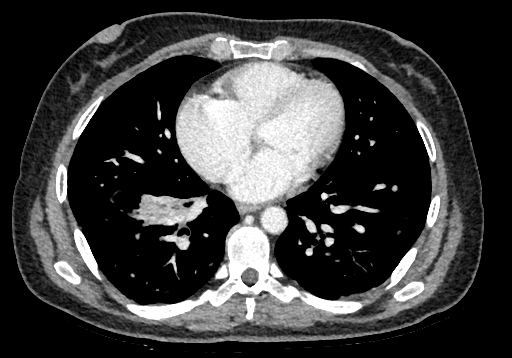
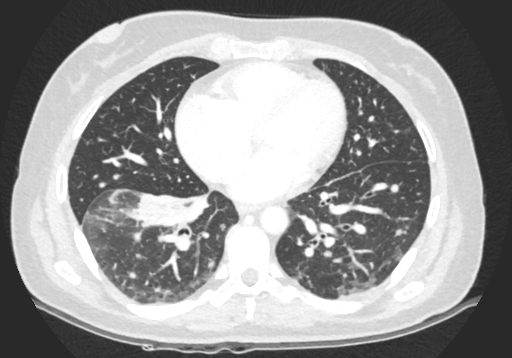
CT of the lungs, contrast-enhanced, transverse slice, shown in a soft-tissue window and a lung window.
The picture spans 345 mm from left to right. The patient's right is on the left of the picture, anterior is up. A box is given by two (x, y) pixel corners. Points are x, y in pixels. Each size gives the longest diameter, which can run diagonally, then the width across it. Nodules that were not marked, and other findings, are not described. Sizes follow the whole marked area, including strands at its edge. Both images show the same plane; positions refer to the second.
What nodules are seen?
At least nine lesions are seen on this slice. (1) 0.6 x 0.4 cm nodule in the lower zone of the right lung, surrounded by aerated lung, within (98, 183)-(106, 188). (2) Nodule, 0.6 x 0.5 cm, in the right lower lung, posteriorly, peripheral, within (128, 272)-(136, 279). (3) 0.8 x 0.6 cm nodule in the right lower lung, posterior, away from the chest wall, within (134, 231)-(141, 242). (4) Nodule, 0.4 x 0.4 cm, in the right lower zone, posterior, at (139, 256). (5) Irregular mass or group of merging nodules, 6.7 x 2.8 cm, in the right lower lobe, within (126, 193)-(225, 231). (6) Nodule, 0.6 x 0.4 cm, in the right lower lung, posteriorly, within (208, 262)-(214, 269). (7) 0.7 x 0.6 cm nodule in the lower zone of the left lung, posterior, away from the chest wall, within (323, 250)-(332, 258). (8) Nodule, 0.8 x 0.5 cm, in the left lower zone, posterior, surrounded by aerated lung, within (332, 257)-(342, 263). (9) 0.7 x 0.5 cm nodule in the left lung, away from the chest wall, within (391, 184)-(399, 192).